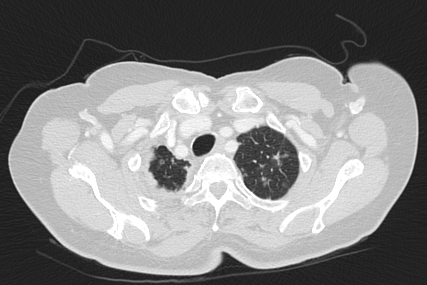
Thoracic CT, contrast-enhanced, axial slice, lung window.
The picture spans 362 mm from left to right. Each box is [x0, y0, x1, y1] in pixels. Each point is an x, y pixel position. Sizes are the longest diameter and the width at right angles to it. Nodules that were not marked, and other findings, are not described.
FINDINGS: This slice shows at least four nodules. (1) Nodule, 2 mm, in the left apical lung, abutting the mediastinal or hilar structures, at (242, 169). (2) 4 x 2 mm nodule in the apical zone of the left lung, at (246, 175). (3) Cluster of touching nodules or irregular nodule, 8 mm, in the left apical lung, posterior, close to the pleura, within [262, 178, 271, 186]. (4) Nodule, 4 mm, in the apical zone of the left lung, at (276, 157).
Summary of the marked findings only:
Multiple pulmonary nodules in the left lung, up to 8 mm here.